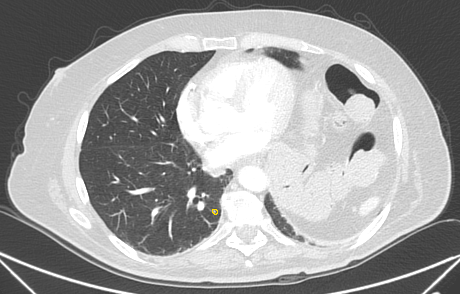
CT of the lungs, transverse slice, lung window (level -600, width 1600 HU).
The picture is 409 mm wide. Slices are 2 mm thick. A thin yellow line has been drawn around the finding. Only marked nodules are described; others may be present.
{"findings": "This slice shows a lung nodule of about 4 mm in the right lower lung, posterior."}